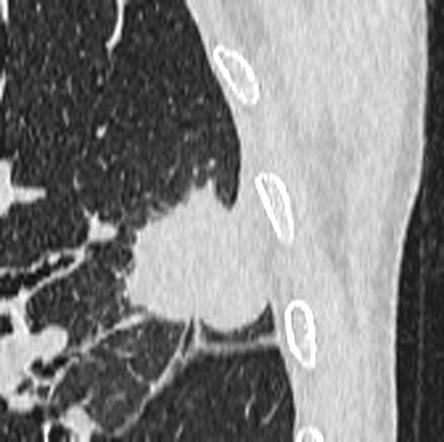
Thoracic CT, enlarged coronal reconstruction, lung window.
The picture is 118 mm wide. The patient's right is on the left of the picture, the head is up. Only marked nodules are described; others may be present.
A solid mass is seen in the lung; it measures about 4.2 x 4.0 cm on this plane. It is dense throughout, with no ground-glass part.